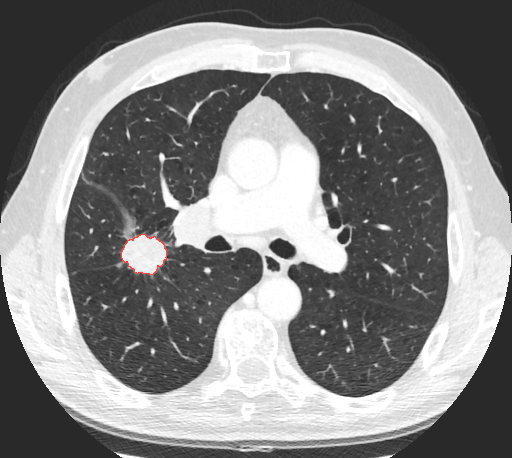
Thoracic CT, axial slice, lung window (level -550, width 1400 HU).
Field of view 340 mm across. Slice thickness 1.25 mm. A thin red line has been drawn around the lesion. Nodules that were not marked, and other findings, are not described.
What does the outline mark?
This slice shows a solid nodule of about 2.9 x 2.6 cm in the right mid lung.